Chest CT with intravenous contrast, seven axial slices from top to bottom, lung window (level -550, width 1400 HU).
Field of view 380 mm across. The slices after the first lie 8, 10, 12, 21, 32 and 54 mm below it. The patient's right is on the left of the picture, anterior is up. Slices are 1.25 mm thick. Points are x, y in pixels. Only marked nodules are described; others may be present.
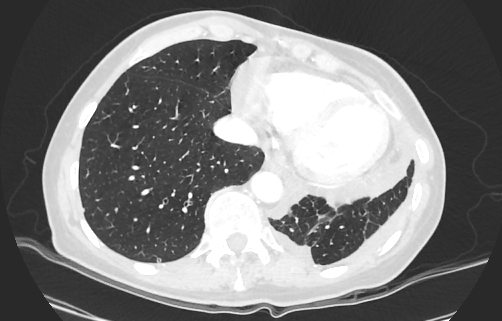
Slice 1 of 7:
Two nodules are seen on this slice. (1) 3 mm nodule in the right lower lung, posterior, away from the chest wall, at (116, 209). (2) 4 mm nodule in the right lower lung, posteriorly, in contact with the chest wall pleura, at (159, 259).
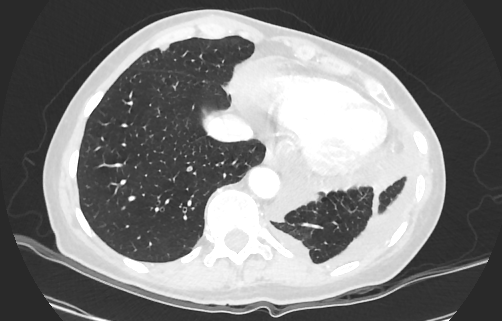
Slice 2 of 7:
Two nodules are seen on this slice. (1) 3 mm nodule in the right lower zone, posterior, at (124, 208). (2) 5 mm nodule in the right lower lung, away from the chest wall, at (190, 168).
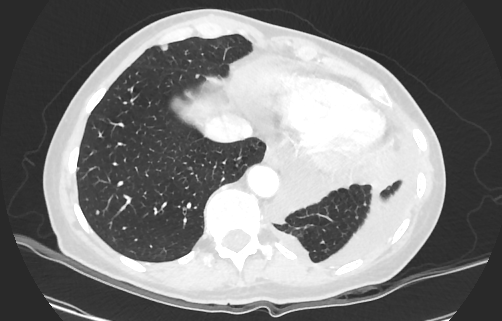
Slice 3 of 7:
Nodule in the right lower lung, posteriorly, peripheral, about 4 mm. It lies about 8 mm from the chest wall pleura. It lies at (98, 212).
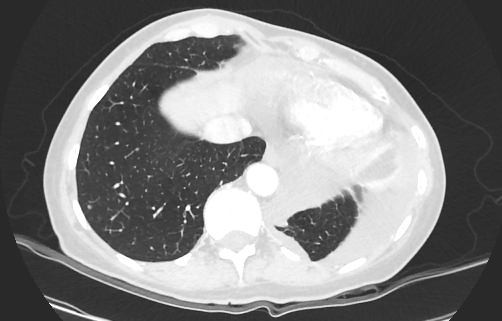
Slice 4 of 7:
There are two pulmonary nodules on this slice. (1) Nodule, 3 mm, in the right lower zone, posterior, peripheral, at (88, 206). (2) Nodule, 3 mm, in the right lower zone, surrounded by aerated lung, at (137, 149).
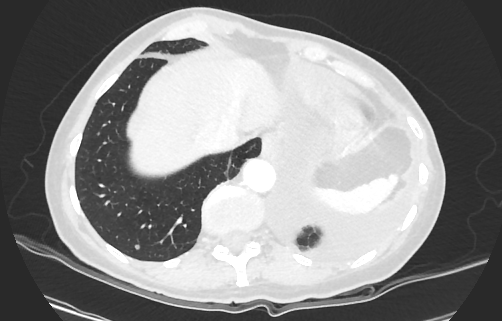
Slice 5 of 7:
There is a nodule in the right lower lung, posteriorly, close to the pleura, measuring about 4 mm. It lies about 6 mm from the chest wall pleura. It lies at (137, 247).
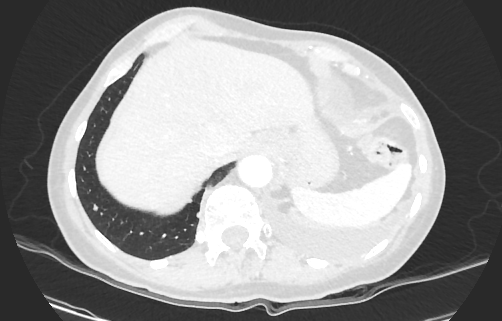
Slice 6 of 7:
Nodule in the right lower lung, posteriorly, close to the pleura, about 4 mm. It lies about 6 mm from the chest wall pleura. Location on the image: (96, 208).
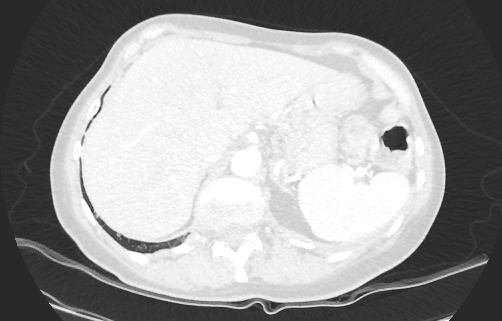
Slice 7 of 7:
This slice shows two pulmonary nodules. (1) Nodule, 3 mm, in the lower zone of the right lung, abutting the pleura, at (97, 216). (2) Nodule, 4 mm, in the lower zone of the right lung, at (118, 235).
Impression: These slices show multiple nodules in the right lung.